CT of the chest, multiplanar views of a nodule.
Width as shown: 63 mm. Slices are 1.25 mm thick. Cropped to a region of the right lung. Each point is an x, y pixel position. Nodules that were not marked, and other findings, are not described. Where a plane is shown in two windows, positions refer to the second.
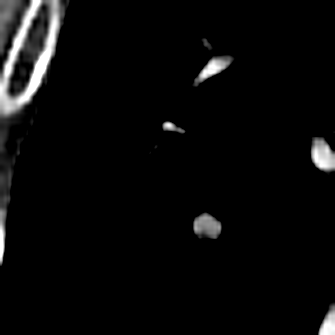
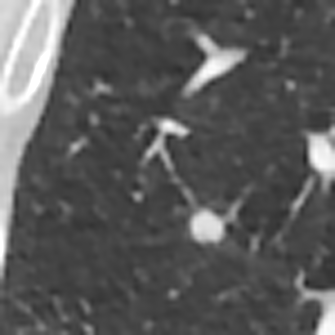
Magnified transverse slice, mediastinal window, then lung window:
Solid nodule in the right lung, away from the chest wall, about 0.6 x 0.5 cm. It is dense throughout, with no ground-glass part. Position: (208, 228).
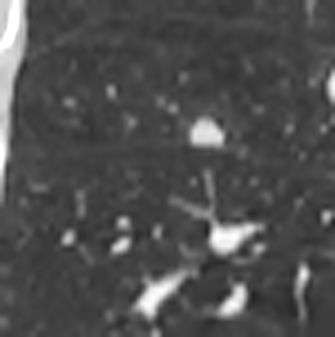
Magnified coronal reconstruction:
There is a solid nodule in the right lung, measuring about 0.6 x 0.6 cm. Location on the image: (207, 131).
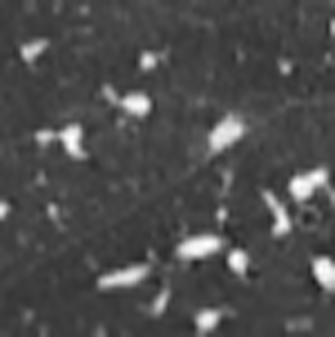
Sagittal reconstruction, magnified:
Oval solid nodule in the right lung, about 0.8 x 0.5 cm. Position: (227, 130).
Summary: Solid nodule in the right lung. It is 0.6 x 0.5 cm at its widest and spans 6 mm craniocaudally.